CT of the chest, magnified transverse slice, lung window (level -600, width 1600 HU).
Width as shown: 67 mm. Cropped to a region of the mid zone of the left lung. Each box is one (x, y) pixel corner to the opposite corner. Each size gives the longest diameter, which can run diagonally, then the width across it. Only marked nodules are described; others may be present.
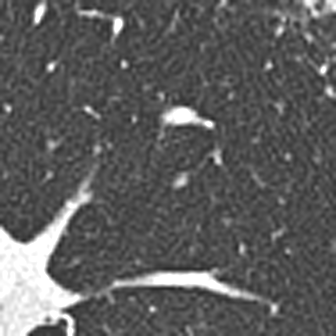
This slice shows a nodule of about 4 mm in the left mid lung. Position: (172, 175) to (188, 192).